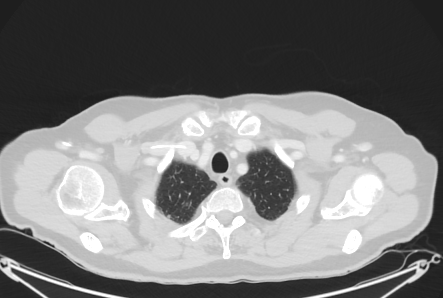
CT of the lungs with intravenous contrast, five axial slices from top to bottom, lung window settings.
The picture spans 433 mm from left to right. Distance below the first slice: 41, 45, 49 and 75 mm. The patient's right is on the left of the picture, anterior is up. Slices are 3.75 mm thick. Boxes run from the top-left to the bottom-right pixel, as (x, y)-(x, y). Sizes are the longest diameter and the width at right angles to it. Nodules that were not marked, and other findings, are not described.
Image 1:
No nodule is marked on this slice.
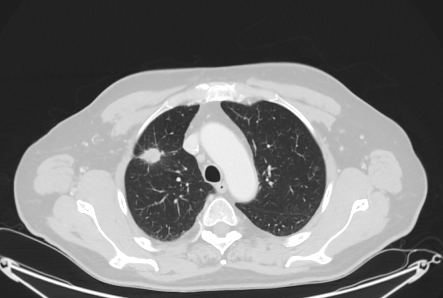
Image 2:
Solid nodule in the right upper lobe, close to the pleura, about 19 by 13 mm. It is dense throughout, with no ground-glass part. Location on the image: (140, 149)-(159, 161).
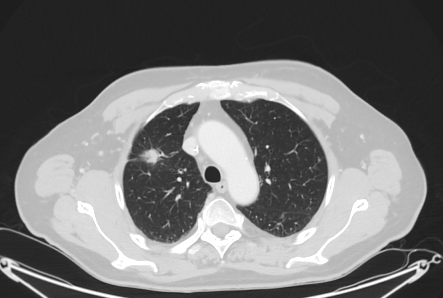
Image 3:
It measures about 13 by 11 mm on this slice. It lies within (146, 150)-(157, 162).
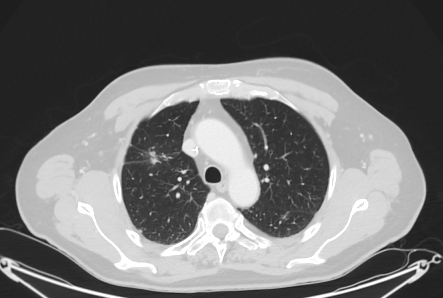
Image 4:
It measures about 13 by 8 mm on this slice. It lies within (150, 152)-(157, 164).
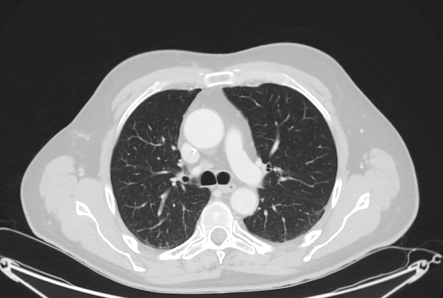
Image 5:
No nodule is recorded at this level.
IMPRESSION: Solid nodule in the right upper lobe, up to 19 mm on these images.